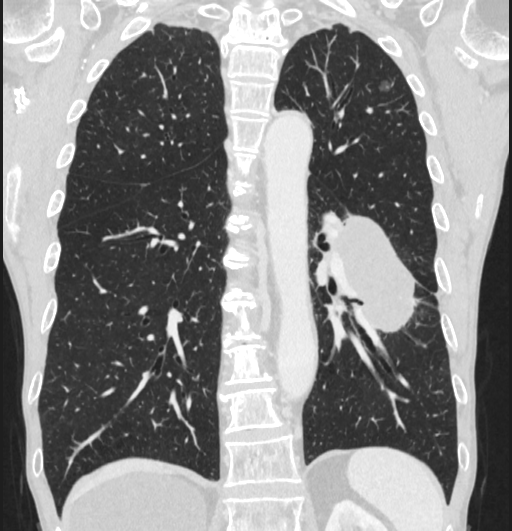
Thoracic CT with intravenous contrast, coronal reformat, lung window settings.
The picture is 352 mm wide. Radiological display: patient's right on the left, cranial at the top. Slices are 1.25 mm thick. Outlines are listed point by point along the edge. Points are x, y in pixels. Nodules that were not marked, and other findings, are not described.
A solid mass is seen in the left mid zone; it measures about 87 by 55 mm on this plane. It is of uniform soft-tissue density and hides the vessels within it. Its edge follows 350,215 323,255 333,280 346,282 341,293 362,302 362,313 355,318 366,319 382,332 396,332 414,312 413,284 418,281 379,224.